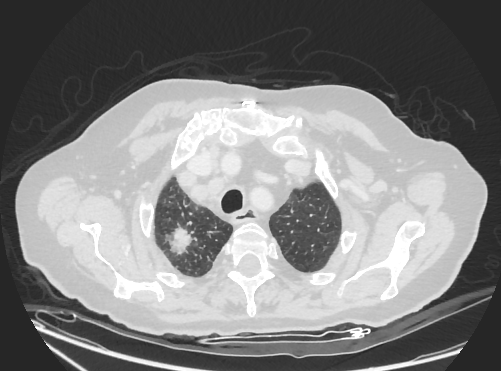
Chest CT with intravenous contrast, an overview slice, then enlarged views.
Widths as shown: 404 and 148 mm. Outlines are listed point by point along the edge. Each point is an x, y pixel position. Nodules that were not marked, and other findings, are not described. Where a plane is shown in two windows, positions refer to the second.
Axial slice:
A solid nodule is seen in the right upper lobe, close to the pleura; it measures about 2.6 x 2.2 cm on this slice. Its outline runs through 178,223 178,227 170,234 166,234 166,241 170,246 170,250 176,255 186,252 185,248 193,239 191,235.
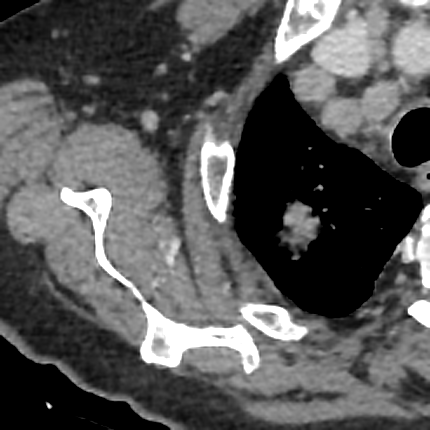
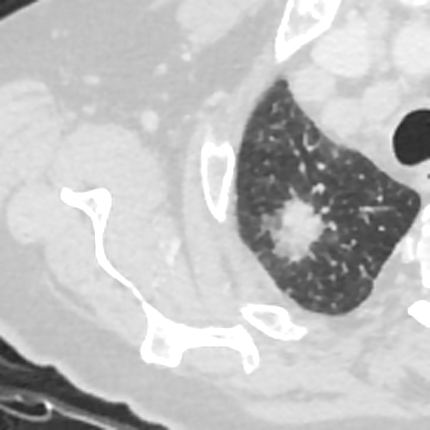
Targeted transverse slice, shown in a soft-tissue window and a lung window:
About 2.6 x 2.2 cm here. It is of uniform soft-tissue density and hides the vessels within it. Its edge follows 292,189 291,198 273,214 263,215 263,230 273,244 273,252 290,265 311,257 309,248 316,243 327,227 323,217.
Impression: Solid nodule in the right upper lobe, up to 2.6 cm on these images.